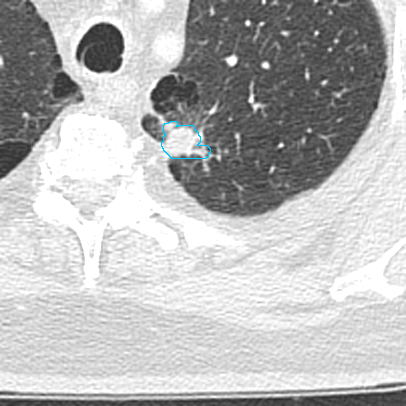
Chest CT, magnified axial image, lung window.
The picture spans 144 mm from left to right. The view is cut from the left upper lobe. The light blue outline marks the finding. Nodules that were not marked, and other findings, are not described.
Solid pulmonary nodule in the left upper lobe, about 1.8 x 1.3 cm.